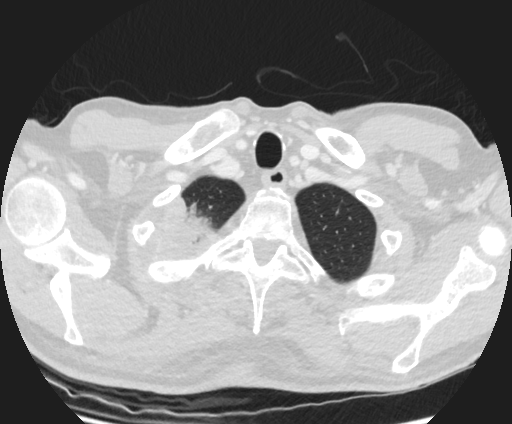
CT of the lungs, contrast-enhanced, axial slice, lung window settings.
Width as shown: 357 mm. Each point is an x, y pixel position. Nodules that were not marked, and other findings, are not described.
FINDINGS: This slice shows a solid mass of about 44 by 42 mm in the right upper lobe, posterior. It lies at (174, 238).